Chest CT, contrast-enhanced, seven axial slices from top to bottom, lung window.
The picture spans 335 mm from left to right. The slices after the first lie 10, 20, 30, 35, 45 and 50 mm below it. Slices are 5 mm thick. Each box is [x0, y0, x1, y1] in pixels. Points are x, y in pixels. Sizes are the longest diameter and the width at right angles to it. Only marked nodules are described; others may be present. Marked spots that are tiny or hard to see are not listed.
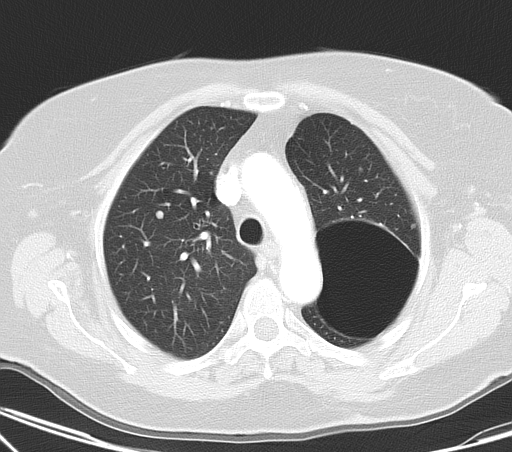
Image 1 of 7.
This slice shows a pulmonary nodule of about 4 mm in the left upper zone, against the costal pleura. Position: (414, 225).
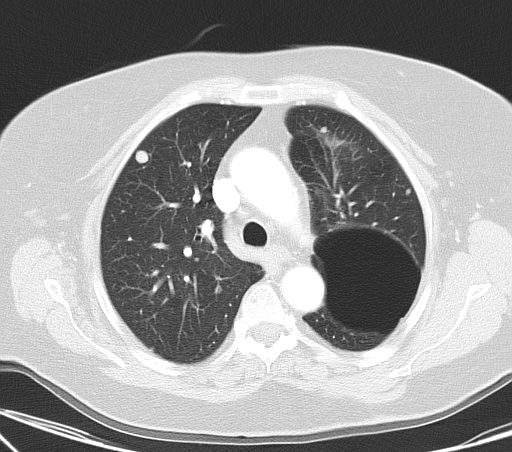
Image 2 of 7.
There are five pulmonary nodules on this slice. (1) Pulmonary nodule, 10 x 9 mm, in the right upper lobe, anterior, subpleural, within [136, 150, 148, 164]. (2) 4 x 2 mm pulmonary nodule in the right upper lung, surrounded by aerated lung, at (197, 259). (3) Pulmonary nodule, 6 x 4 mm, in the right upper zone, away from the chest wall, within [215, 285, 221, 293]. (4) Pulmonary nodule, 6 mm, in the upper zone of the left lung, anterior, within [320, 126, 328, 134]. (5) Pulmonary nodule, 6 x 4 mm, in the left upper zone, at (407, 193).
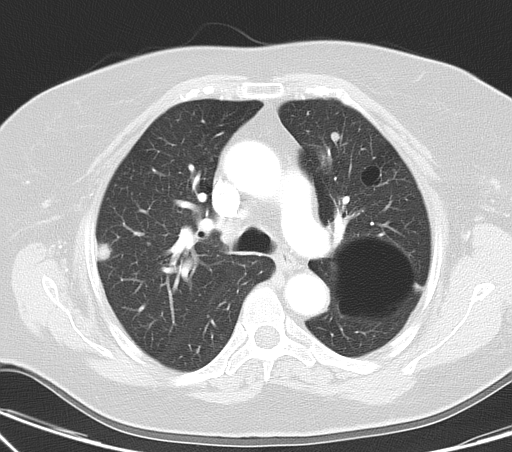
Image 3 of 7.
This slice shows two pulmonary nodules. (1) 13 x 9 mm solid pulmonary nodule in the right lung, within [98, 243, 111, 261]. (2) Pulmonary nodule, 7 x 5 mm, in the left upper lung, anteriorly, surrounded by aerated lung, within [331, 133, 339, 141].
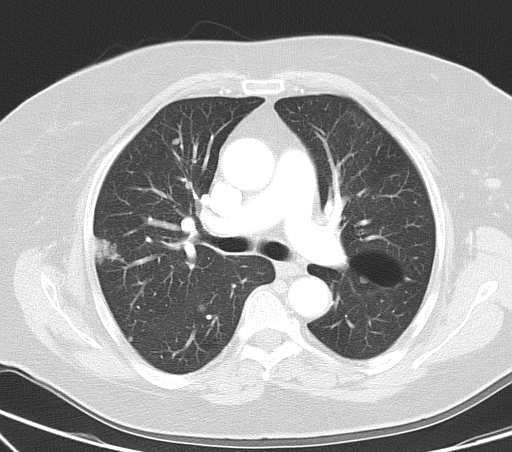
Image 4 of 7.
There are five pulmonary nodules on this slice. (1) 21 x 18 mm solid pulmonary nodule in the right lung, against the costal pleura, within [94, 236, 119, 264]. (2) Pulmonary nodule, 5 mm, in the right lung, posteriorly, abutting the pleura, within [128, 336, 134, 341]. (3) 6 x 4 mm pulmonary nodule in the right lung, anteriorly, away from the chest wall, within [172, 138, 179, 144]. (4) 6 mm pulmonary nodule in the right lung, posterior, within [197, 305, 204, 312]. (5) 6 mm pulmonary nodule in the left lung, within [360, 277, 368, 283].
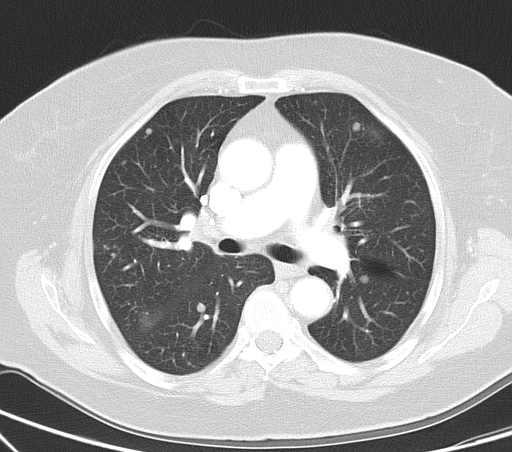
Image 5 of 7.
This slice shows at least four nodules. (1) 4 mm pulmonary nodule in the right lung, anterior, subpleural, at (149, 131). (2) Pulmonary nodule, 7 mm, in the right lung, posteriorly, away from the chest wall, within [197, 304, 207, 312]. (3) 6 mm pulmonary nodule in the left lung, anteriorly, subpleural, within [354, 122, 360, 130]. (4) Pulmonary nodule, 6 mm, in the left lung, within [360, 274, 369, 283].
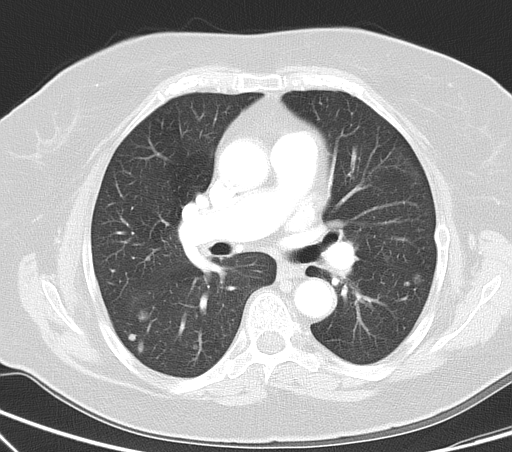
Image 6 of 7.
This slice shows seven pulmonary nodules. (1) 6 mm pulmonary nodule in the right mid zone, posterior, subpleural, within [128, 334, 135, 341]. (2) Pulmonary nodule, 7 x 4 mm, in the right mid zone, posteriorly, at (140, 346). (3) Pulmonary nodule, 9 x 5 mm, in the right mid lung, posterior, within [137, 313, 148, 321]. (4) Pulmonary nodule, 4 mm, in the right mid zone, away from the chest wall, at (149, 258). (5) 5 mm pulmonary nodule in the mid zone of the right lung, posterior, within [192, 344, 199, 349]. (6) 4 mm pulmonary nodule in the mid zone of the left lung, at (407, 284). (7) Pulmonary nodule, 7 x 5 mm, in the left mid zone, within [413, 275, 421, 284].
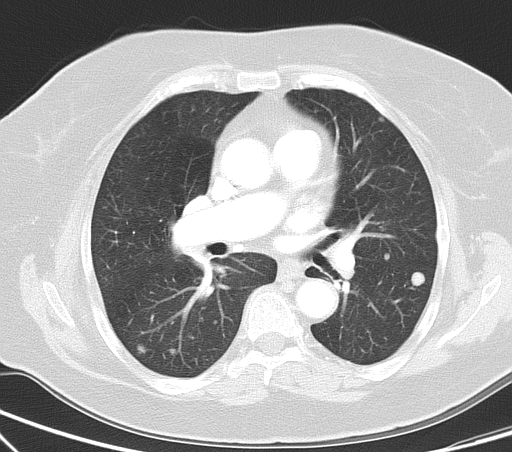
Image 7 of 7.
This slice shows six pulmonary nodules. (1) 7 x 5 mm pulmonary nodule in the mid zone of the right lung, posteriorly, peripheral, within [137, 343, 145, 352]. (2) 5 x 3 mm pulmonary nodule in the mid zone of the right lung, posteriorly, within [169, 350, 176, 353]. (3) 4 mm pulmonary nodule in the right mid lung, posterior, surrounded by aerated lung, at (215, 322). (4) Pulmonary nodule, 4 mm, in the left mid zone, anteriorly, within [378, 118, 384, 122]. (5) 5 mm pulmonary nodule in the left mid zone, surrounded by aerated lung, at (386, 257). (6) Pulmonary nodule, 10 x 10 mm, in the left mid zone, subpleural, within [412, 272, 425, 286].
Conclusion: These slices show multiple nodules in both lungs.